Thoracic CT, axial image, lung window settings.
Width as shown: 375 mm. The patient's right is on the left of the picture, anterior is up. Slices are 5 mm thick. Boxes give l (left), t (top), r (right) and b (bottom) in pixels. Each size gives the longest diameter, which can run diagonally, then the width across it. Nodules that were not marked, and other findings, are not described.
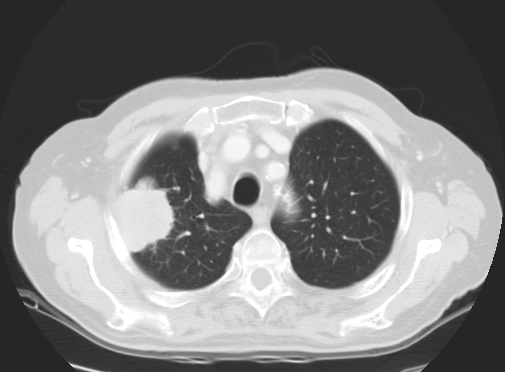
Description: Solid mass in the upper zone of the right lung, abutting the pleura, about 52 x 46 mm. It is dense throughout, with no ground-glass part. Its bounding box is l=113, t=183, r=173, b=252.
Summary: Upper zone of the right lung: solid mass, 52 mm.